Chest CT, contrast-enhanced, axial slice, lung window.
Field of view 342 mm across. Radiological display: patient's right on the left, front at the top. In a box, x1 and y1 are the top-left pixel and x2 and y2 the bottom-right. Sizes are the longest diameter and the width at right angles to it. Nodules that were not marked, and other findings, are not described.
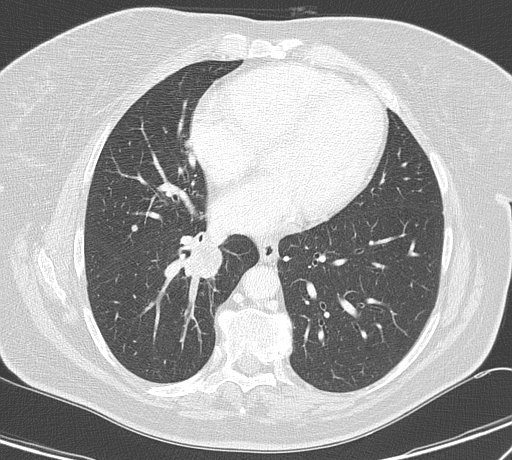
There is a nodule in the right lung, surrounded by aerated lung, measuring about 0.5 x 0.5 cm. Its bounding box is x1=132 y1=225 x2=138 y2=231.